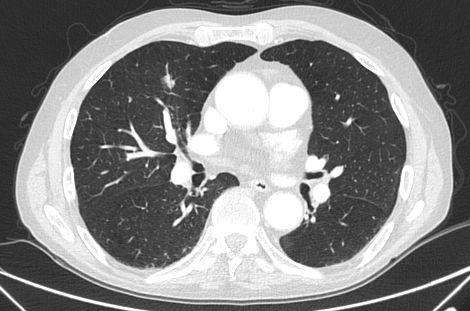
Chest CT, series of six axial images, cranial to caudal, lung window settings.
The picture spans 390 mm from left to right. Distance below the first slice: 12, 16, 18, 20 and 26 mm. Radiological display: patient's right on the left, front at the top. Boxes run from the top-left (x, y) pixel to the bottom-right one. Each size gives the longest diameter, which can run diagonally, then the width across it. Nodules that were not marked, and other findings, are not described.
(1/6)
An oval nodule is seen in the mid zone of the right lung, anteriorly, away from the chest wall; it measures about 12 by 9 mm on this slice. Its bounding box is (164, 75) to (175, 89).
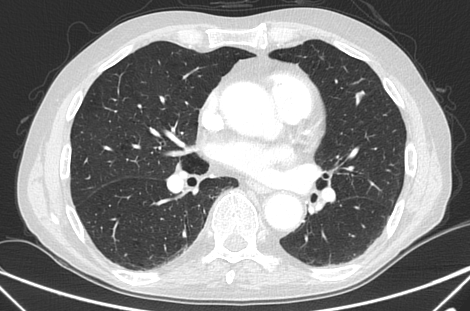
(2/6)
An ovoid nodule is seen in the left lung, anterior; it measures about 12 by 7 mm on this slice. It lies within (356, 91) to (365, 104).
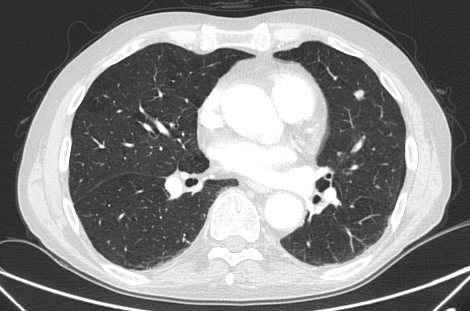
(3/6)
There is a round nodule in the left lung, anterior, measuring about 9 mm. It lies within (354, 90) to (364, 100).
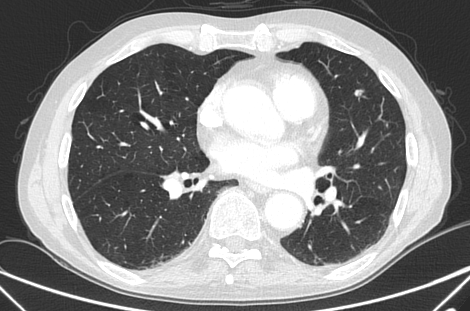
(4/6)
Nodule in the left lung, anterior, about 8 by 6 mm. Its bounding box is (355, 90) to (364, 96).
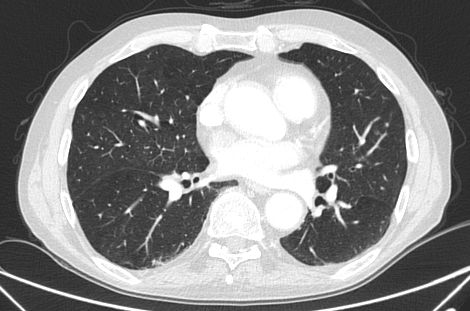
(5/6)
There is a solid nodule in the right lung, posterior, measuring about 9 by 7 mm. Position: (153, 259) to (163, 266).
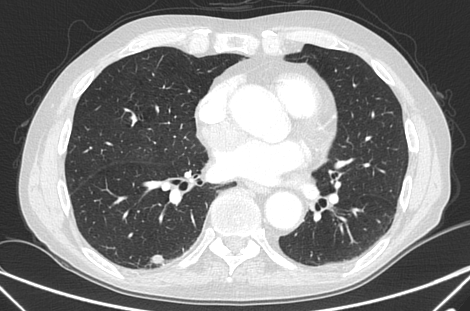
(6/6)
This slice shows a solid nodule of about 12 by 9 mm in the right lung, posterior. Its bounding box is (151, 255) to (165, 264).
Conclusion: Multiple pulmonary nodules in both lungs.